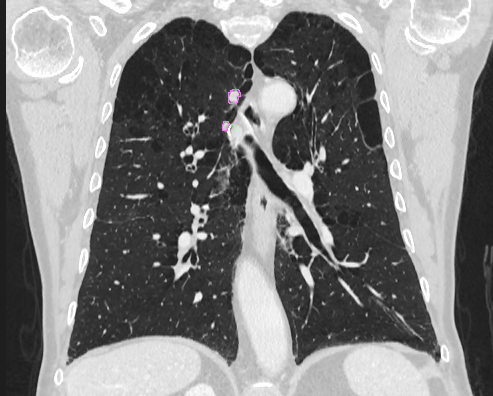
Chest CT with intravenous contrast, coronal reformat, lung window settings.
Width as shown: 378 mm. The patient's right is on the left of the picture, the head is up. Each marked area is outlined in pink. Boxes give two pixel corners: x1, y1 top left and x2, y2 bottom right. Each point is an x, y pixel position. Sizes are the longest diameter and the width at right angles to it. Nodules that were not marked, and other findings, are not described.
Findings: This plane shows two pulmonary nodules. (1) Pulmonary nodule, 6 by 4 mm, in the right upper lung, at (226, 124). (2) Solid pulmonary nodule, 11 by 8 mm, within x1=229 y1=90 x2=239 y2=102.
IMPRESSION: Two pulmonary nodules, the largest 11 mm on this plane.